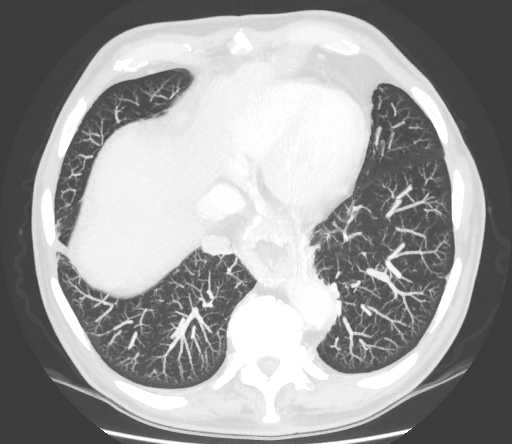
Chest CT, axial maximum intensity projection, 12 mm slab, lung window settings.
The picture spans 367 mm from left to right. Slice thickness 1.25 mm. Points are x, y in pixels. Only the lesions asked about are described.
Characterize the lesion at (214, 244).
Solid mass in the right lower lobe, about 3.1 x 1.7 cm.